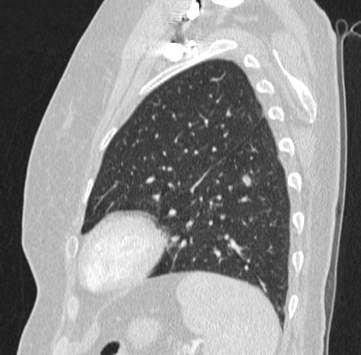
CT of the chest, contrast-enhanced, sagittal reformatted image, lung window settings.
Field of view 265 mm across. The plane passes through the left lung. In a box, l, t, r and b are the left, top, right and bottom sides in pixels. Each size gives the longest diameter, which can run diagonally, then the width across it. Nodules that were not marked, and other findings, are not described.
Solid nodule in the mid zone of the left lung, posterior, about 7 mm. It is of uniform soft-tissue density and hides the vessels within it. Location on the image: l=243, t=177, r=251, b=184.